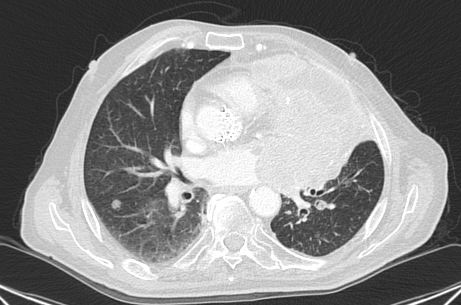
Chest CT, axial image, lung window (level -500, width 1500 HU).
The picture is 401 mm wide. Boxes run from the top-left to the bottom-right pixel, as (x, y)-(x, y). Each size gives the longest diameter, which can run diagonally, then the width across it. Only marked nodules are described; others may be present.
Findings: Solid nodule in the right lung, posteriorly, about 9 by 7 mm. It lies within (112, 201)-(121, 208).